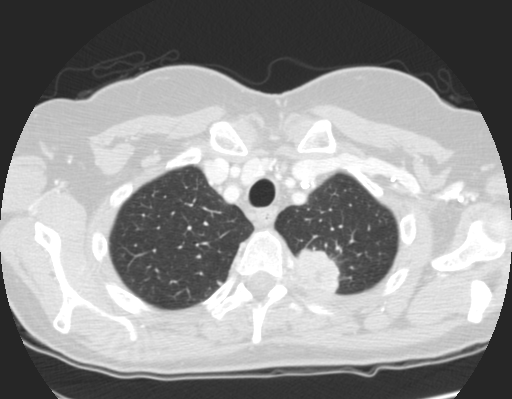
Thoracic CT, contrast-enhanced, axial image, lung window (level -500, width 1500 HU).
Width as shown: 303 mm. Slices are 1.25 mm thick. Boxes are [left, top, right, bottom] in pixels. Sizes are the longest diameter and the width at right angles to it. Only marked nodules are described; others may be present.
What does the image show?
Solid mass in the left upper lung, posteriorly, about 3.2 x 1.8 cm.
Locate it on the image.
It lies within [295, 248, 340, 293].